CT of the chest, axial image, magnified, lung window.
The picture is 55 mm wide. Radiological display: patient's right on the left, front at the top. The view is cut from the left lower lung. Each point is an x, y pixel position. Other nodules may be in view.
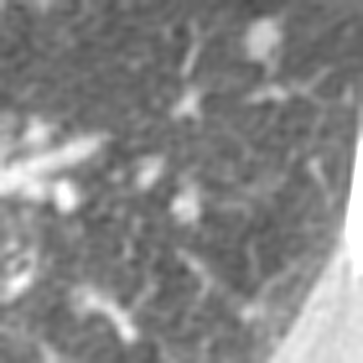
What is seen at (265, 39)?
Pulmonary nodule in the left lung, about 0.6 x 0.5 cm.
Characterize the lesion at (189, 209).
Pulmonary nodule in the lower zone of the left lung, surrounded by aerated lung, about 0.6 x 0.4 cm.